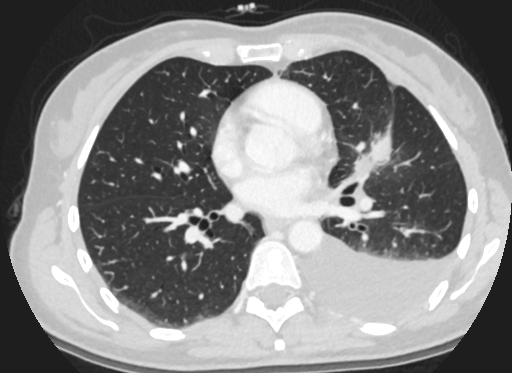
CT of the chest with intravenous contrast, axial slice, lung window (level -450, width 1500 HU).
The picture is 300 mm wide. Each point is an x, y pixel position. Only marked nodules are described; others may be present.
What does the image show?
A solid lung mass is seen in the left lung; it measures about 2.8 x 1.4 cm on this slice.
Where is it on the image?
It lies at (381, 147).